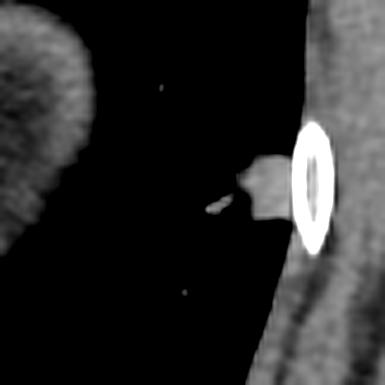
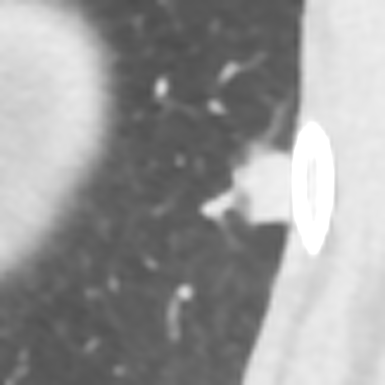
Chest CT, one nodule in several planes.
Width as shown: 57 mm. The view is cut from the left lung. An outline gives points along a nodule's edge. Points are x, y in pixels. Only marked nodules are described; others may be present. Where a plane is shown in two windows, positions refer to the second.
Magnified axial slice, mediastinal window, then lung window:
Solid nodule in the left lung, against the costal pleura, about 15 x 12 mm. On the soft-tissue window it remains visible, about 50 HU. Outline: 293,158 273,143 257,144 232,183 205,206 206,213 282,227 294,213 298,168.
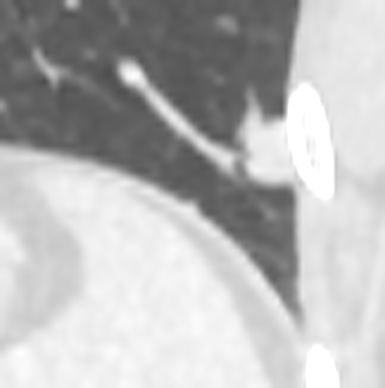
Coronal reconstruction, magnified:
This plane shows a solid nodule of about 11 x 9 mm in the left lung. Its edge follows 251,118 238,164 260,184 290,184 283,121.
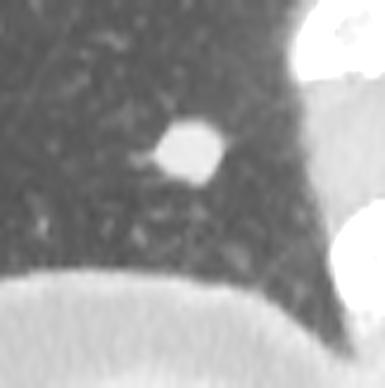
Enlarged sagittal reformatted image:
A solid nodule is seen in the left lung; it measures about 11 x 10 mm on this plane. Outline: 190,118 162,138 150,159 170,176 202,185 223,163 222,133 209,118.
Conclusion: Solid nodule in the left lung. It is 15 x 12 mm at its widest and spans 10 mm craniocaudally.